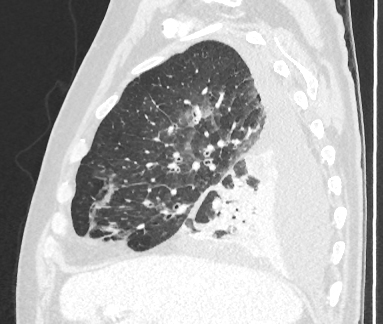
CT of the chest, contrast-enhanced, sagittal reformat, lung window (level -550, width 1400 HU).
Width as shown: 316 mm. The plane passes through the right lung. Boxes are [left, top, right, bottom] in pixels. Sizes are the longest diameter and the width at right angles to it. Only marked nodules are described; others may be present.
{"findings": "A solid mass is seen in the right lung, posteriorly; it measures about 32 by 22 mm on this plane.", "position": "Its bounding box is [245, 157, 278, 181]."}